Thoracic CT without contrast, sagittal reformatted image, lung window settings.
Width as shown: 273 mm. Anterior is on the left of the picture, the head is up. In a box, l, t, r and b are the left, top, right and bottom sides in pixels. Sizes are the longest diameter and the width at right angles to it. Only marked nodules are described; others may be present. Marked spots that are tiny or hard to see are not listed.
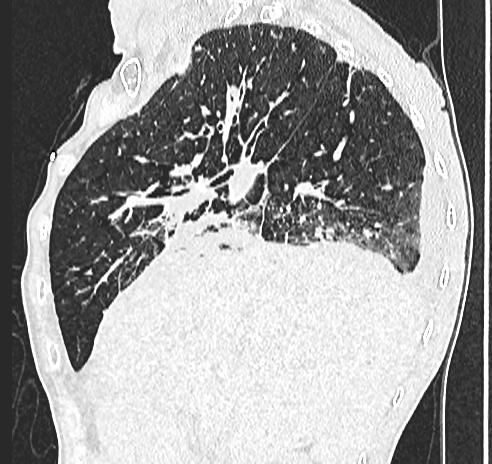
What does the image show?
There is a solid nodule in the lung, measuring about 6 mm.
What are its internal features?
It is of uniform soft-tissue density and hides the vessels within it.
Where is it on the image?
Position: l=231, t=88, r=239, b=96.